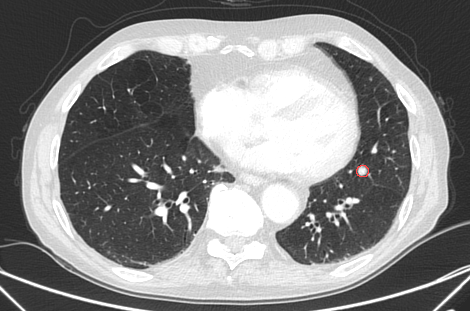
Thoracic CT, axial slice through the lower lungs, lung window (level -550, width 1400 HU).
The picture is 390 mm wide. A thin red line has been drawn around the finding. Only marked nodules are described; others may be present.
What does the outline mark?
There is a solid nodule in the left lower lung, away from the chest wall, measuring about 0.9 x 0.8 cm.
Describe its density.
It is of uniform soft-tissue density and hides the vessels within it.